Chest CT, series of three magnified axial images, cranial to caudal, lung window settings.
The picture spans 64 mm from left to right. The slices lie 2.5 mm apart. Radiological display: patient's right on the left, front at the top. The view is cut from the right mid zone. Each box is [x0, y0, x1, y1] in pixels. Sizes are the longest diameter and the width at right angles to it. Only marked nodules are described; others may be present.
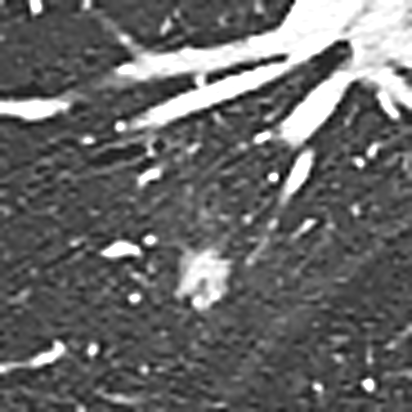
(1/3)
There is a solid pulmonary nodule in the mid zone of the right lung, measuring about 9 by 7 mm. Location on the image: [179, 255, 230, 302].
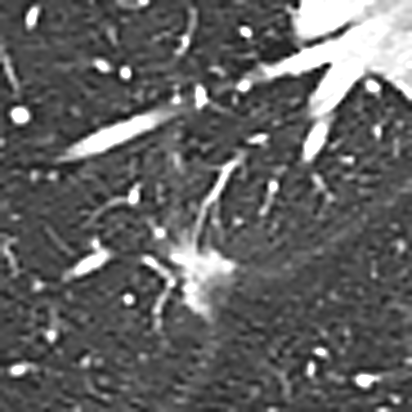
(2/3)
It measures about 10 by 8 mm on this slice. Position: [181, 251, 232, 311].
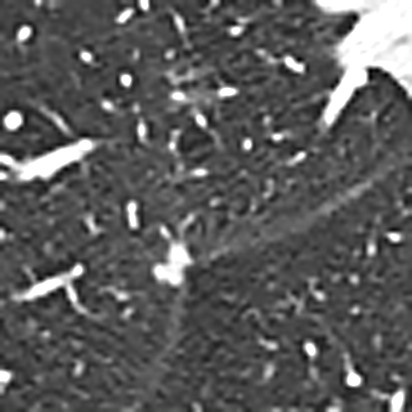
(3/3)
The pulmonary nodule measures about 6 by 4 mm here. Position: [166, 246, 187, 281].
Conclusion: Solid pulmonary nodule in the mid zone of the right lung, up to 10 mm on these images.